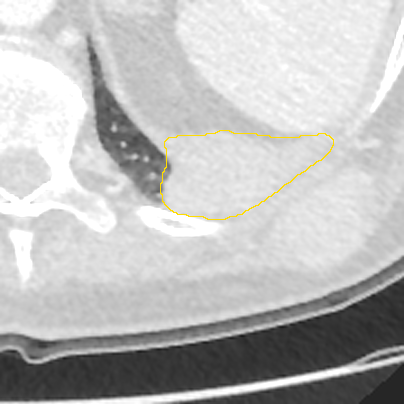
Chest CT, axial slice, magnified, lung window.
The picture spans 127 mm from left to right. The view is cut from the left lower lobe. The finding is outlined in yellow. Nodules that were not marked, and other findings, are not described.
Findings: Solid mass in the left lower lobe, about 56 by 29 mm.